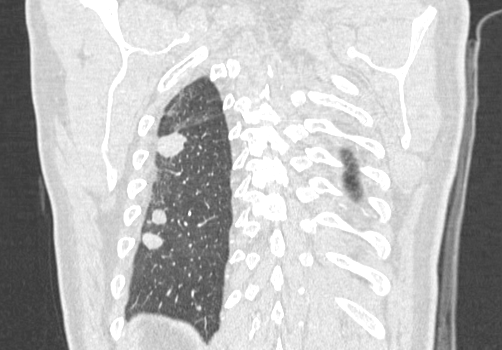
Chest CT, contrast-enhanced, coronal reconstruction, lung window.
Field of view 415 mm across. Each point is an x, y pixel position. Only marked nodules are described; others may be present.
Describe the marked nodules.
There are four pulmonary nodules on this plane. (1) 19 by 14 mm solid nodule in the right lower lung, at (151, 241). (2) 17 by 14 mm solid nodule in the lower zone of the right lung, at (158, 217). (3) 25 by 20 mm solid nodule in the right mid zone, at (170, 146). (4) Nodule, 4 mm, in the basal zone of the right lung, at (199, 308).